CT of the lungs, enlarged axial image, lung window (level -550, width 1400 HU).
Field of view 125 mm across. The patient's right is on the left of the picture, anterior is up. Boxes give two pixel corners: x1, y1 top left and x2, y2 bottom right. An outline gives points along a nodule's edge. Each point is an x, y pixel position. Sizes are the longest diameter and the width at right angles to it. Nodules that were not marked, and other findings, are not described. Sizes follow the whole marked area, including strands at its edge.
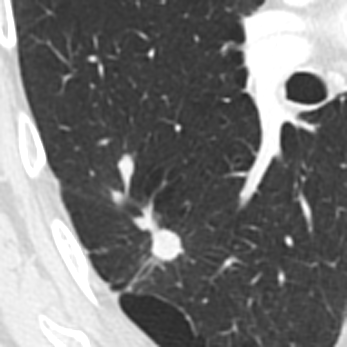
This slice shows at least two nodules. (1) Irregular nodule or cluster of touching nodules, 19 x 7 mm, within x1=111 y1=156 x2=135 y2=206. (2) Cluster of touching nodules or irregular nodule, 23 x 14 mm, outline 150,203 143,209 141,217 134,221 137,226 151,234 154,255 168,263 184,253 177,234 169,229 161,229 155,223.